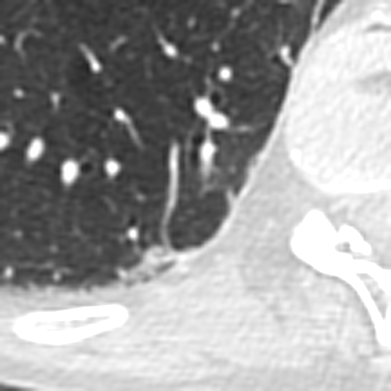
CT of the chest, magnified axial slice, lung window (level -550, width 1400 HU).
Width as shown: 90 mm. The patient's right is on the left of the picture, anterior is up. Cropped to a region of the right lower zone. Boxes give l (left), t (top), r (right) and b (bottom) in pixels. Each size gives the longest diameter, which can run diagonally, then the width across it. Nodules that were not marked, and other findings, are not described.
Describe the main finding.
There is a solid pulmonary nodule in the right lower zone, measuring about 1.5 x 0.6 cm.
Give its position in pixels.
Position: l=121, t=243, r=176, b=281.